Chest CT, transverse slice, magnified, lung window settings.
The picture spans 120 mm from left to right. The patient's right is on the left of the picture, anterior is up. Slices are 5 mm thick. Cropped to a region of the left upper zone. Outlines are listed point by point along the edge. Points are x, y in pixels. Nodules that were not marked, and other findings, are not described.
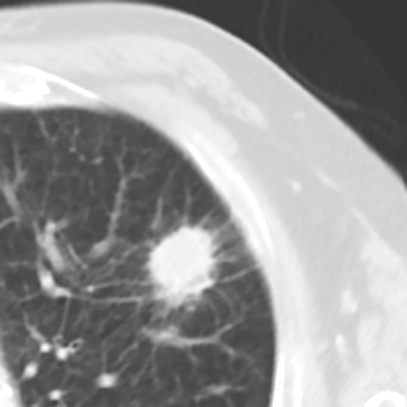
FINDINGS: This slice shows a solid mass of about 26 by 22 mm in the upper zone of the left lung. Outline: (180, 226) (150, 251) (145, 269) (152, 284) (152, 295) (167, 308) (180, 308) (193, 313) (216, 280) (218, 249) (206, 229).